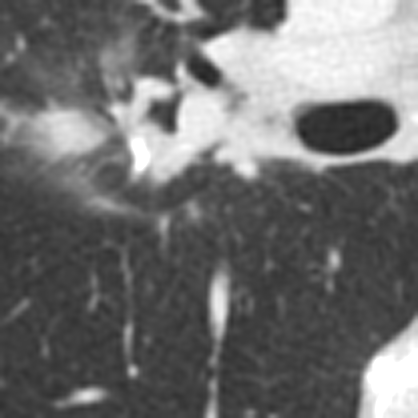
Chest CT, transverse slice, magnified, lung window settings.
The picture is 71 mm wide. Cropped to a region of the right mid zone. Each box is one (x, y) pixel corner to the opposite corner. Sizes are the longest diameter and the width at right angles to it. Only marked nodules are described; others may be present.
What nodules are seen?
Two nodules are seen on this slice. (1) 15 x 10 mm solid nodule in the right lung, within (24, 109) to (111, 164). (2) Solid lesion, 10 x 9 mm, in the right mid zone, within (145, 129) to (192, 180).